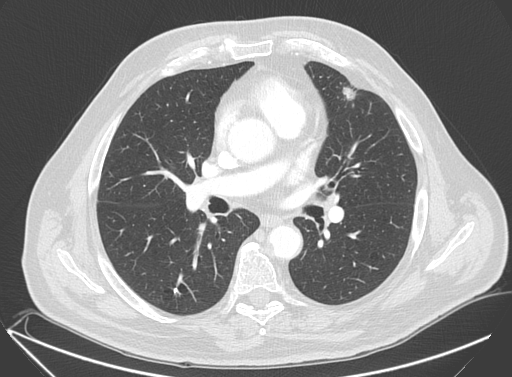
CT of the lungs with intravenous contrast, transverse slice, lung window.
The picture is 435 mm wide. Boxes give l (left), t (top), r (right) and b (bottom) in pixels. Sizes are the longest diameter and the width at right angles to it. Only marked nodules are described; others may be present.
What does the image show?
This slice shows a solid nodule of about 12 by 8 mm in the left mid zone, anteriorly.
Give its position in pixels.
Location on the image: l=343, t=88, r=354, b=100.